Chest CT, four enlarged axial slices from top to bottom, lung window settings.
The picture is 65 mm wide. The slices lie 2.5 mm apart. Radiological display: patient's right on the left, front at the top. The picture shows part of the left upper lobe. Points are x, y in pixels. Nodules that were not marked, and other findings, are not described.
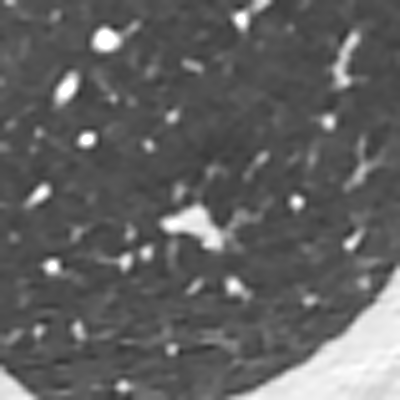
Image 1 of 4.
A solid nodule is seen in the left upper lobe; it measures about 6 mm on this slice. Location on the image: (197, 224).
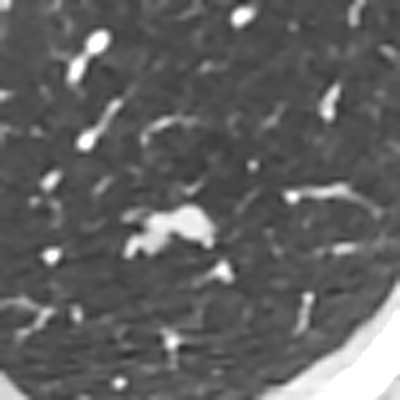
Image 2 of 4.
It measures about 7 mm in its largest part on this slice. On this slice it appears as two separate parts. Location on the image: (193, 224).
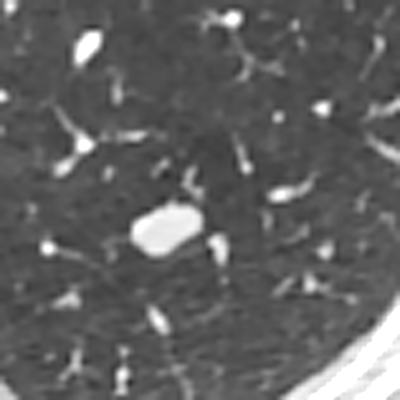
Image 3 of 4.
It measures about 12 x 7 mm on this slice.
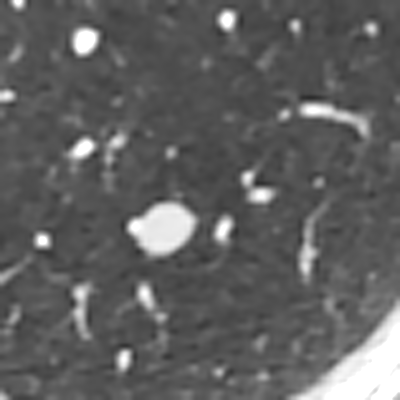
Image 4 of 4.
It measures about 11 x 9 mm on this slice.
Impression: Solid nodule in the left upper lobe, up to 12 mm on these images.